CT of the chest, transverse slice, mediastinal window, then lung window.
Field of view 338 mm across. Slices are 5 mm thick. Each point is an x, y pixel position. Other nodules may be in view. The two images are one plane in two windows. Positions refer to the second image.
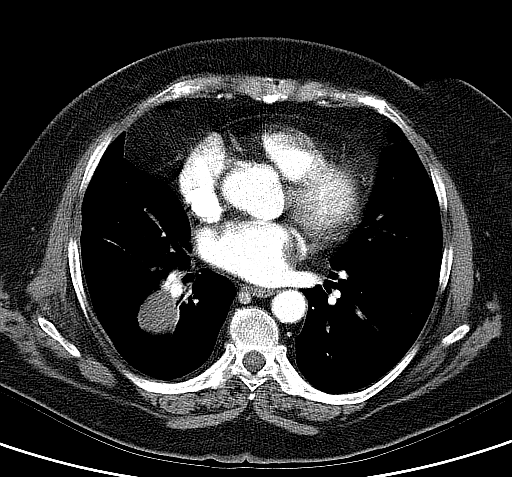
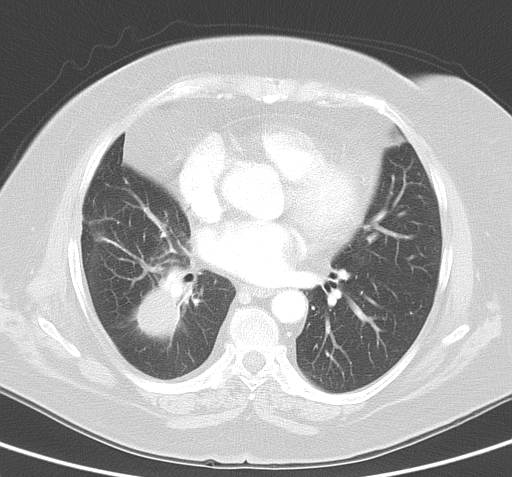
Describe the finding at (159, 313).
Solid mass in the right mid zone, posterior, abutting the mediastinal or hilar structures, about 3.5 x 2.9 cm. It is dense throughout, with no ground-glass part. On the soft-tissue window it remains visible, about 20 HU.